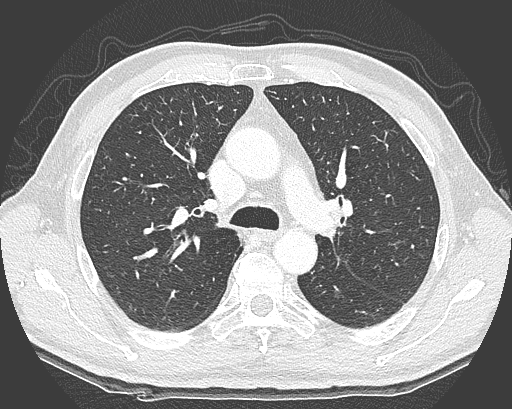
CT of the lungs, seven axial slices from top to bottom, lung window (level -600, width 1600 HU).
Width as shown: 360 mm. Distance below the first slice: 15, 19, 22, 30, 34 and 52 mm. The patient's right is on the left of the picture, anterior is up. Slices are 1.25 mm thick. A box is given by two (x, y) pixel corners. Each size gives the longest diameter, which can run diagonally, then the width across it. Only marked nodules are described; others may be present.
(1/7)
No marked nodule on this slice.
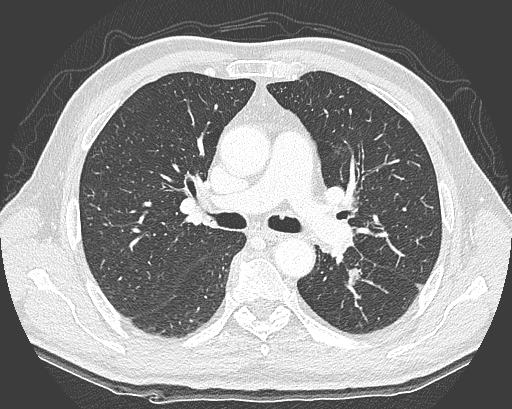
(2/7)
This slice shows a solid nodule of about 1.4 x 0.8 cm in the mid zone of the left lung, posteriorly. This slice passes near its upper edge. It lies within (348, 269)-(358, 286).
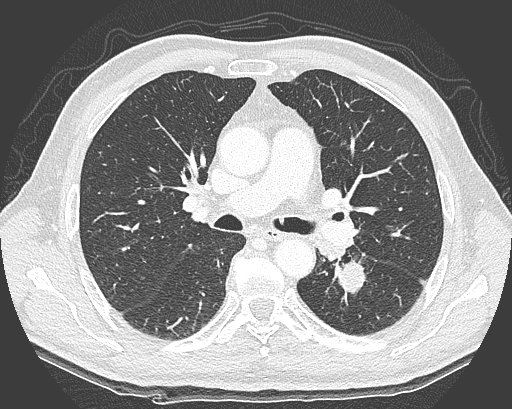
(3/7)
At this level it is about 2.2 x 2.0 cm. Location on the image: (338, 262)-(365, 293).
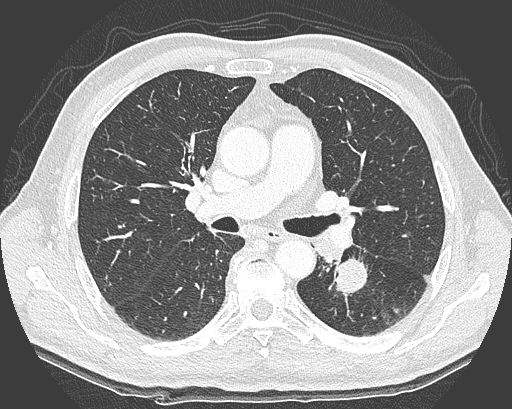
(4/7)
The nodule measures about 2.6 x 2.3 cm here. It is of uniform soft-tissue density and hides the vessels within it. It lies within (336, 259)-(368, 292).
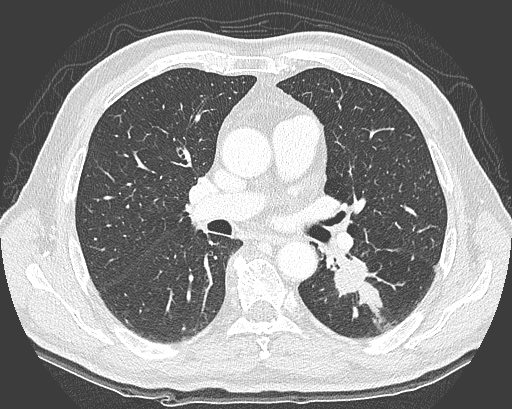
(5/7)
About 2.7 x 2.1 cm here. It lies within (335, 260)-(367, 294).
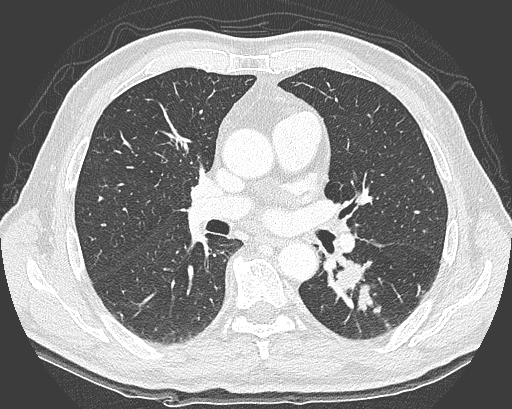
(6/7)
About 2.3 x 2.0 cm here. Its bounding box is (336, 260)-(364, 292).
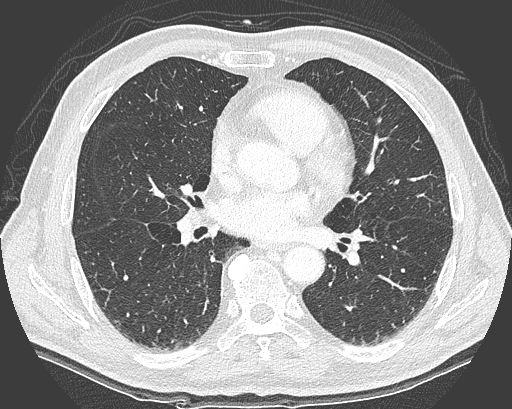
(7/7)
No marked nodule on this slice.
Conclusion: Solid nodule in the left mid lung. It is 2.7 x 2.1 cm at its widest and spans 24 mm craniocaudally.